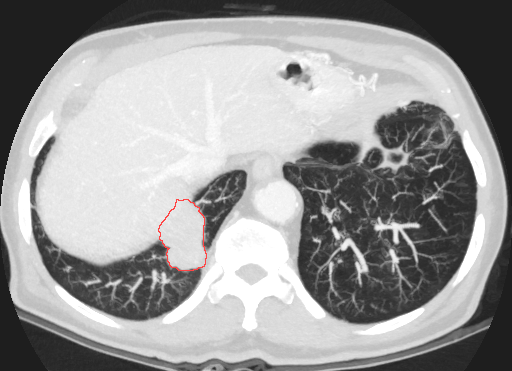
CT of the lungs, contrast-enhanced, axial MIP over 11 mm, lung window (level -450, width 1500 HU).
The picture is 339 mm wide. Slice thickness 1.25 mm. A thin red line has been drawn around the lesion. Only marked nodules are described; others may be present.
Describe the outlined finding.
Solid mass in the right basal zone, about 4.7 x 3.1 cm.